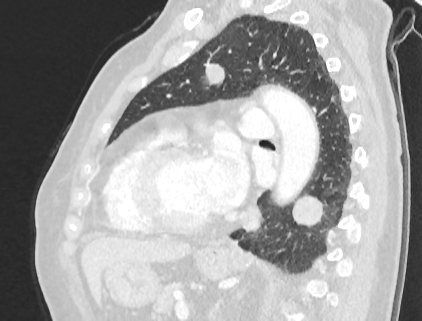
CT of the lungs, sagittal reformatted image, lung window (level -500, width 1500 HU).
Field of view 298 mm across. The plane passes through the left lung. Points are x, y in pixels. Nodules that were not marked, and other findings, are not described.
{"findings": "Three nodules are seen on this plane. (1) 17 x 13 mm solid pulmonary nodule in the left upper lobe, at (214, 71). (2) Solid pulmonary nodule, 15 x 10 mm, in the left lower lobe, at (253, 216). (3) Solid pulmonary nodule, 23 x 22 mm, in the left lower lobe, posterior, at (308, 210).", "impression": "Three pulmonary nodules, the largest 23 mm on this plane."}